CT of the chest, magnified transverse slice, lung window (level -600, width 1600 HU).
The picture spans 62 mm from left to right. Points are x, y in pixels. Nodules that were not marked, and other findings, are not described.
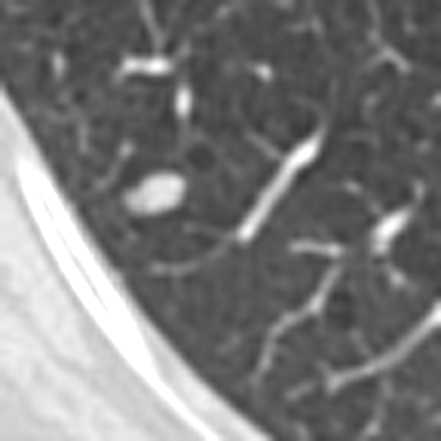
Solid nodule in the lung, about 6 x 4 mm. This slice passes near its upper edge. Location on the image: (164, 195).